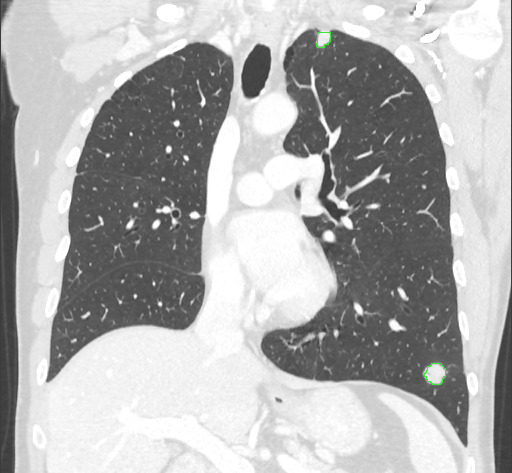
Chest CT, contrast-enhanced, coronal reconstruction, lung window (level -600, width 1600 HU).
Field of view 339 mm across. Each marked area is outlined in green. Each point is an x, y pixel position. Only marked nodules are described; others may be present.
This plane shows two pulmonary nodules. (1) 12 by 9 mm solid nodule in the left apical lung, at (323, 38). (2) Solid nodule, 14 by 12 mm, in the left lower zone, at (435, 373).